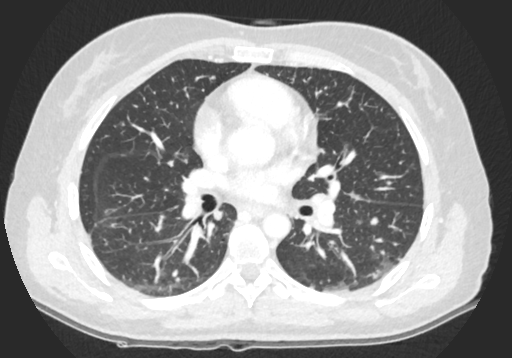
CT of the chest with intravenous contrast, an overview slice, then enlarged views.
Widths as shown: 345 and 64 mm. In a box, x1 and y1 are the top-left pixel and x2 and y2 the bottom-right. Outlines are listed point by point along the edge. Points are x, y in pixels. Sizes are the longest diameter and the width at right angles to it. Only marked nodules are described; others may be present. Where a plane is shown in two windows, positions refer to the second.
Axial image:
This slice shows three pulmonary nodules. (1) Pulmonary nodule, 0.4 x 0.3 cm, in the right mid lung, posteriorly, subpleural, at (177, 280). (2) 0.9 x 0.7 cm solid pulmonary nodule in the mid zone of the right lung, abutting the mediastinal or hilar structures, within x1=214 y1=211 x2=223 y2=221. (3) 0.7 x 0.6 cm pulmonary nodule in the left mid zone, away from the chest wall, within x1=370 y1=216 x2=379 y2=225.
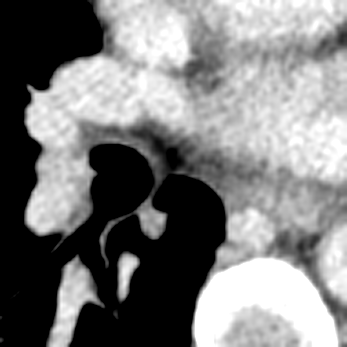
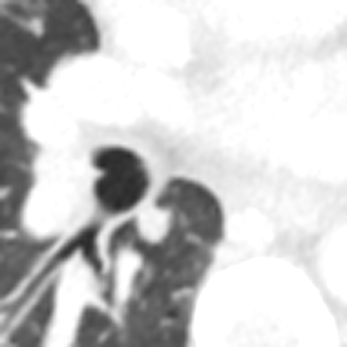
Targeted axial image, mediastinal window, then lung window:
There is a solid pulmonary nodule in the mid zone of the right lung, against the mediastinum or hilum, measuring about 0.9 x 0.7 cm. It is of uniform soft-tissue density and hides the vessels within it. Its outline runs through 149,208 139,217 142,243 162,247 174,228 174,213.
Summary: These slices show multiple nodules in both lungs.